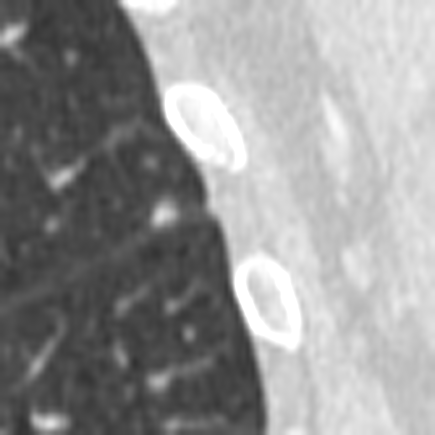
Thoracic CT, magnified coronal reformatted image, lung window (level -500, width 1500 HU).
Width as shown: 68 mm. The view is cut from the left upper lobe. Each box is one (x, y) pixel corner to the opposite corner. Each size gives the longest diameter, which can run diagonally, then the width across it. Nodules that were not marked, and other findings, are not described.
- Findings: This plane shows a nodule of about 5 mm in the left upper lobe.
- Position: Its bounding box is (154, 205) to (181, 229).